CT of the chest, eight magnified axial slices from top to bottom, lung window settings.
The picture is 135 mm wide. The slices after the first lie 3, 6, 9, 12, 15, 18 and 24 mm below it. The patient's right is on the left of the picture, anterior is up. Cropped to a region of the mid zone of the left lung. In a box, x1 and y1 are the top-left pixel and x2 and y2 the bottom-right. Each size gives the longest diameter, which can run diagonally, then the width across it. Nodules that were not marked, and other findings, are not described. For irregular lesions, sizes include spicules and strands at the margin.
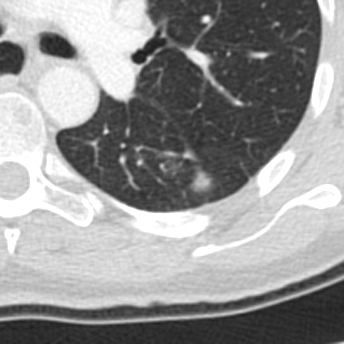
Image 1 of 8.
Solid pulmonary nodule in the left mid lung, about 10 x 8 mm. Its bounding box is x1=190 y1=168 x2=211 y2=193.
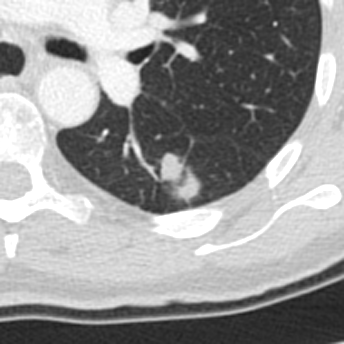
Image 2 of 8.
A solid pulmonary nodule is seen in the left mid lung; it measures about 21 x 14 mm on this slice. Its bounding box is x1=161 y1=154 x2=202 y2=203.
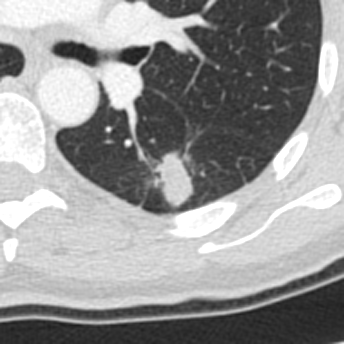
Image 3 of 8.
A solid pulmonary nodule is seen in the left mid lung; it measures about 23 x 15 mm on this slice. Its bounding box is x1=156 y1=150 x2=195 y2=209.
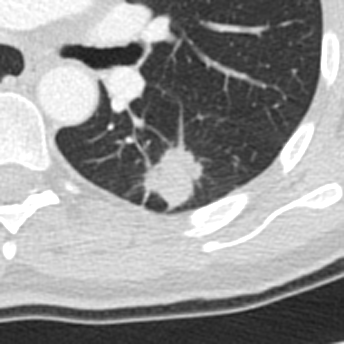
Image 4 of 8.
There is a solid pulmonary nodule in the mid zone of the left lung, measuring about 28 x 22 mm. It lies within x1=143 y1=142 x2=202 y2=211.
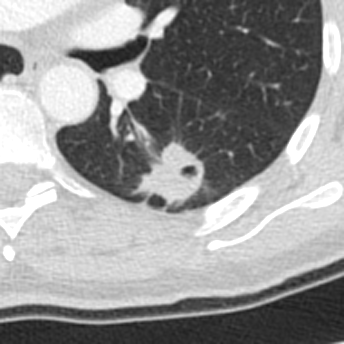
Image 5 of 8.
Solid mass in the mid zone of the left lung, about 31 x 25 mm. Position: x1=131 y1=143 x2=204 y2=207.
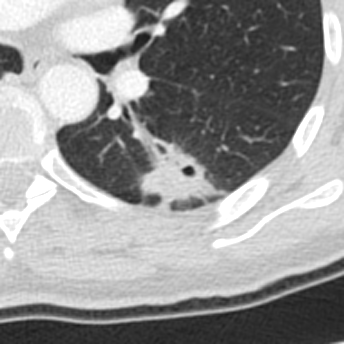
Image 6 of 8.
An irregular solid mass is seen in the left mid zone; it measures about 34 x 24 mm on this slice. Location on the image: x1=139 y1=147 x2=226 y2=207.
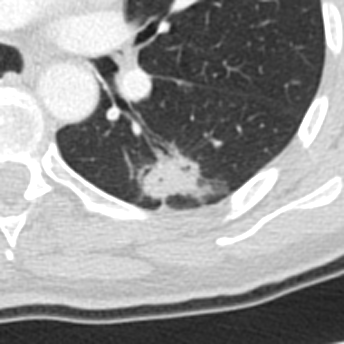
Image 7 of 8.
This slice shows an irregular solid pulmonary nodule of about 29 x 22 mm in the left mid zone. It is dense throughout, with no ground-glass part. Its bounding box is x1=143 y1=144 x2=213 y2=202.
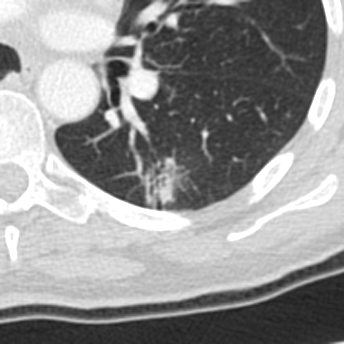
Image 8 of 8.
A solid pulmonary nodule is seen in the left mid zone; it measures about 10 x 7 mm on this slice. Its bounding box is x1=158 y1=179 x2=174 y2=203.
Summary: Solid pulmonary nodule in the left mid zone, up to 34 mm on these images.